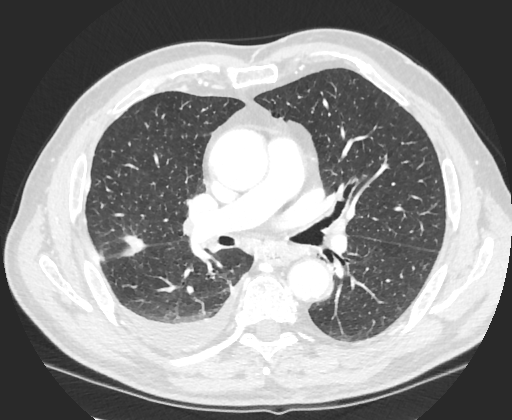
Chest CT, contrast-enhanced, six axial slices from top to bottom, lung window settings.
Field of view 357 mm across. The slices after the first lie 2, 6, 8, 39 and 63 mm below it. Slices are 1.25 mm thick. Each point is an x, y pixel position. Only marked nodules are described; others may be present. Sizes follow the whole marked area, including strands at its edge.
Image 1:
Solid nodule in the right mid zone, about 1.5 x 1.4 cm. It lies at (136, 244).
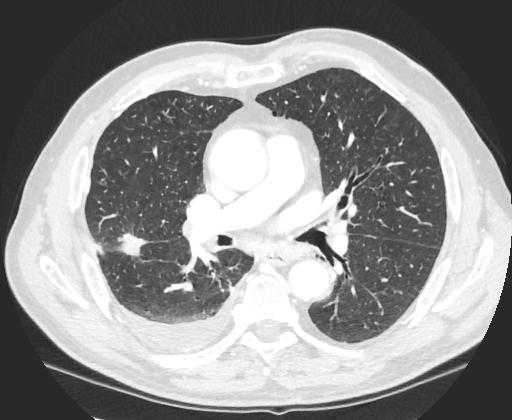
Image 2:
There is an irregular solid nodule in the mid zone of the right lung, measuring about 1.9 x 1.4 cm. It is of uniform soft-tissue density and hides the vessels within it. Position: (132, 244).
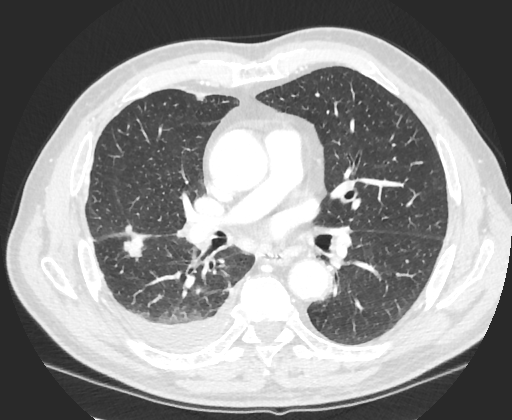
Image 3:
There is a solid nodule in the right mid lung, measuring about 1.8 x 1.4 cm. Location on the image: (133, 247).
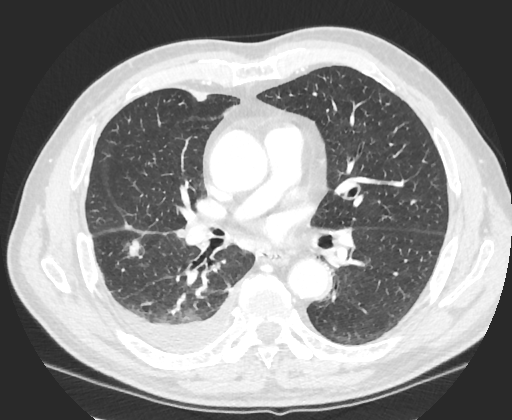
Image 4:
A solid nodule is seen in the right mid zone; it measures about 1.0 x 0.6 cm on this slice. Location on the image: (134, 248).
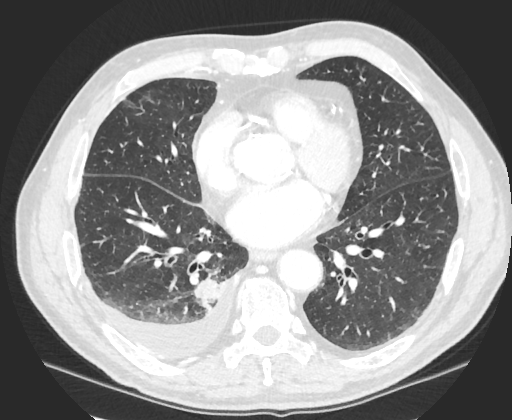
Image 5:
There is a solid nodule in the right lower lobe, posteriorly, measuring about 2.4 x 1.5 cm. It lies at (210, 289).
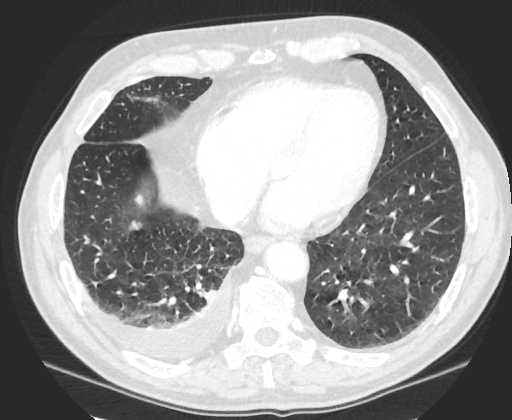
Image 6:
No nodule is recorded at this level.
IMPRESSION: Two nodules are seen on these slices in the right lung.